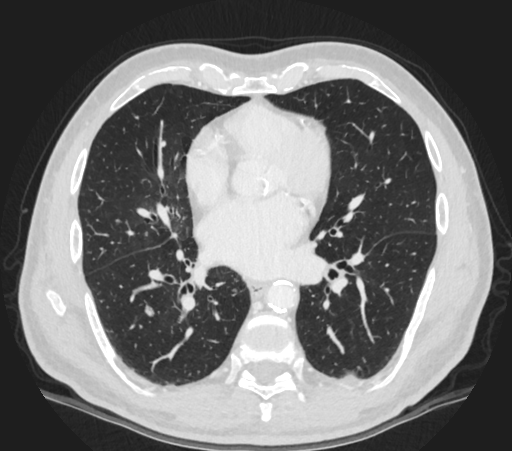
CT of the lungs, contrast-enhanced, whole-chest slice followed by magnified views.
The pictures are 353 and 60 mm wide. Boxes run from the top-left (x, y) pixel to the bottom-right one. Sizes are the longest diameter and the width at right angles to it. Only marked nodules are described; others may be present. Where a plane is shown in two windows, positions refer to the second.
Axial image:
An ovoid solid nodule is seen in the right lung, posterior, surrounded by aerated lung; it measures about 0.8 x 0.5 cm on this slice. It lies within (145, 306) to (153, 316).
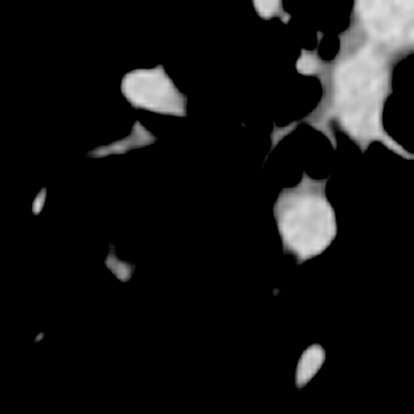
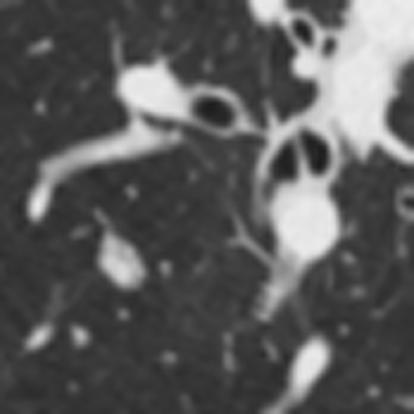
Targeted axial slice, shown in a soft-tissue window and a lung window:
Oval solid nodule in the right lung, surrounded by aerated lung, about 0.8 x 0.5 cm. Location on the image: (100, 238) to (142, 289).
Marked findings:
Solid nodule in the right lung, up to 0.8 cm on these images.